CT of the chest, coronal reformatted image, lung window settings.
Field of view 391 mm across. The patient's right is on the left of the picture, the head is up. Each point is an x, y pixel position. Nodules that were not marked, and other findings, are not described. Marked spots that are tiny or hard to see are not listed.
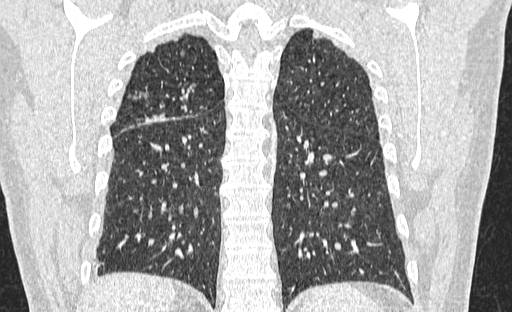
A nodule is seen in the right upper lung; it measures about 6 x 4 mm on this plane. Location on the image: (142, 94).